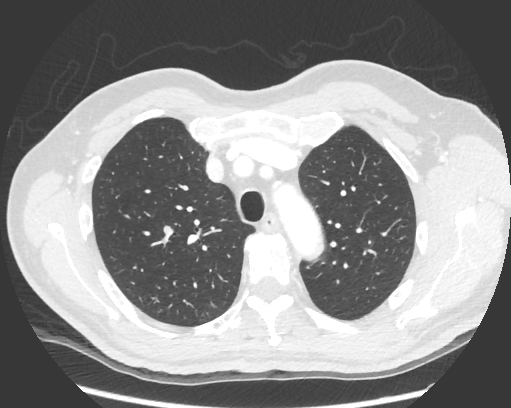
CT of the lungs, contrast-enhanced, series of six axial images, cranial to caudal, lung window settings.
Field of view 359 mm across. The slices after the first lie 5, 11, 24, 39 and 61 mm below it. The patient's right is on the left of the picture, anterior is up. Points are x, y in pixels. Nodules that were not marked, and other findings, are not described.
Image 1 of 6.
Solid lesion in the right upper lung, about 6 mm. It lies at (167, 228).
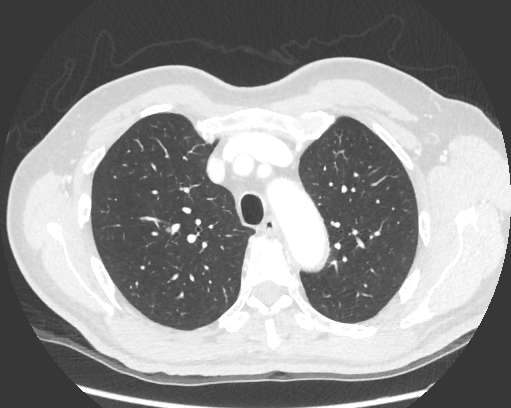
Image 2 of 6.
This slice shows a solid lesion of about 5 x 3 mm in the right upper lung. This slice passes near its lower edge. Position: (169, 230).
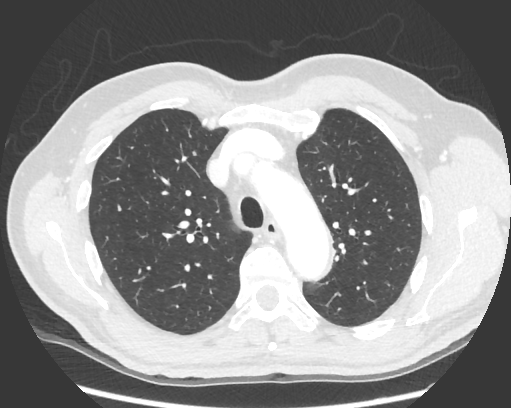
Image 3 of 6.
Nodule in the right upper lung, anterior, about 4 mm. It is larger on the slices below. Position: (194, 153).
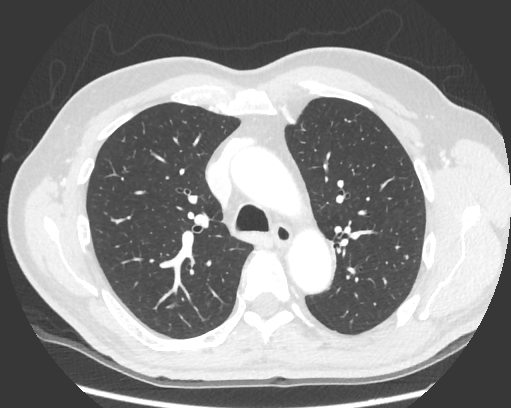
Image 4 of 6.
There is a nodule in the left upper lung, close to the pleura, measuring about 4 mm. It lies about 8 mm from the chest wall pleura. Location on the image: (406, 255).
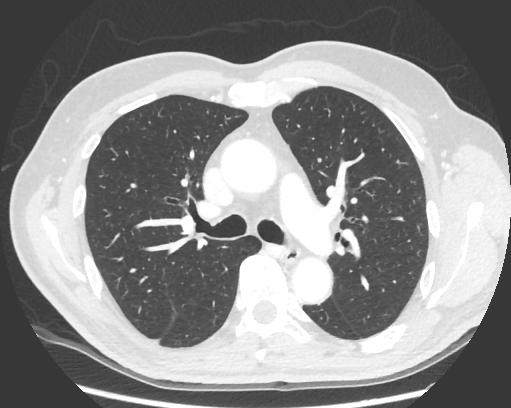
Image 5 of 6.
Nodule in the left mid lung, anterior, surrounded by aerated lung, about 4 mm. It lies at (319, 159).
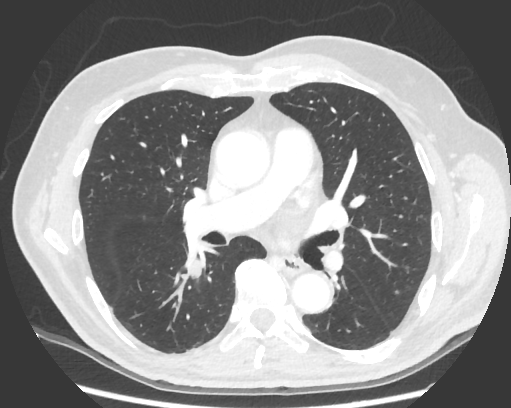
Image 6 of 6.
Two nodules are seen on this slice. (1) Solid nodule, 16 x 10 mm, in the mid zone of the right lung, at (196, 269). (2) Nodule, 5 mm, in the mid zone of the left lung, posteriorly, at (397, 292).
Summary: These slices show multiple nodules in both lungs.